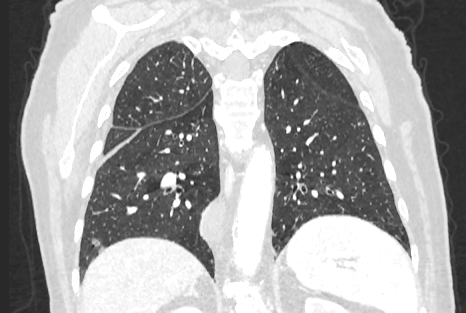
CT of the lungs, contrast-enhanced, coronal reconstruction, lung window.
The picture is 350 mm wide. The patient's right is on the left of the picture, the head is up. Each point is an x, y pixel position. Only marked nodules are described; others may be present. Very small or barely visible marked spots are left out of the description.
On this image: This plane shows at least two nodules. (1) Solid pulmonary nodule, 6 x 4 mm, in the right basal lung, at (96, 242). (2) Solid pulmonary nodule, 6 x 4 mm, in the right basal lung, at (102, 248).
Summary: Multiple pulmonary nodules in the right lung, up to 6 mm here.